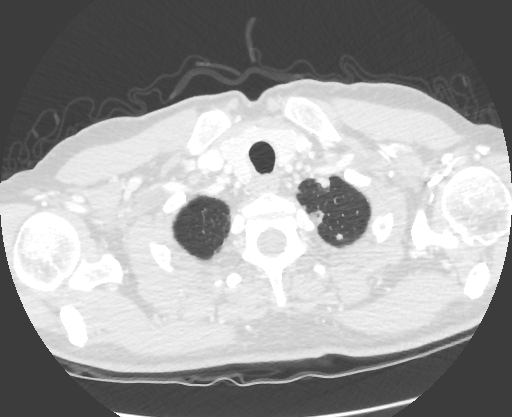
Chest CT, contrast-enhanced, axial image, lung window (level -600, width 1600 HU).
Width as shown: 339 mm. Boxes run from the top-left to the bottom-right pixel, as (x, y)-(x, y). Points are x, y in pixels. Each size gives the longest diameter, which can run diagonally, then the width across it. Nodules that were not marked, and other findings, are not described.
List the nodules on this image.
There are three pulmonary nodules on this slice. (1) 9 x 7 mm nodule in the left apical zone, posterior, abutting the mediastinal or hilar structures, within (312, 212)-(322, 224). (2) Solid nodule, 9 x 7 mm, in the left apical zone, subpleural, within (318, 177)-(329, 187). (3) Nodule, 4 mm, in the left apical zone, posterior, subpleural, at (339, 236).